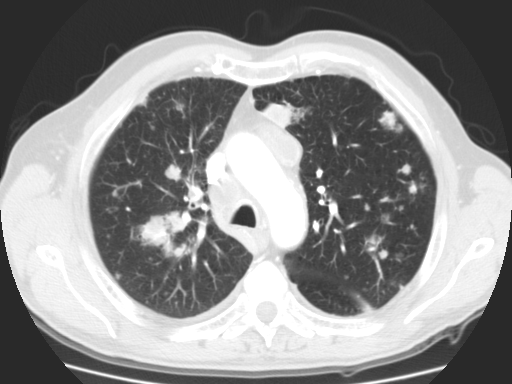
CT of the chest, axial slice at the level of the upper lung zones, lung window.
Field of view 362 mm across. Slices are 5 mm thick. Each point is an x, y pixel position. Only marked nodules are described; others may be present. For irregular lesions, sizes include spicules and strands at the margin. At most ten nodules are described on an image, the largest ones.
Numerous pulmonary lesions are seen on this slice. (1) 3.4 x 3.2 cm group of merging nodules or irregular mass in the right upper zone, surrounded by aerated lung, at (158, 232). (2) Nodule, 1.2 x 1.1 cm, in the right upper lung, away from the chest wall, at (174, 172). (3) 0.7 x 0.5 cm nodule in the upper zone of the right lung, anteriorly, at (180, 107). (4) Nodule, 1.0 x 1.0 cm, in the right upper lung, abutting the mediastinal or hilar structures, at (195, 193). (5) 2.2 x 1.7 cm nodule in the upper zone of the left lung, anterior, abutting the mediastinal or hilar structures, at (278, 114). (6) 1.0 x 0.7 cm nodule in the left upper lung, posteriorly, surrounded by aerated lung, at (384, 254). (7) Nodule, 0.7 x 0.6 cm, in the left upper zone, at (384, 219). (8) 1.9 x 1.2 cm nodule in the left upper zone, anteriorly, at (388, 120). (9) Nodule, 0.8 x 0.7 cm, in the upper zone of the left lung, at (407, 169). (10) 0.6 x 0.6 cm nodule in the left upper zone, at (412, 188).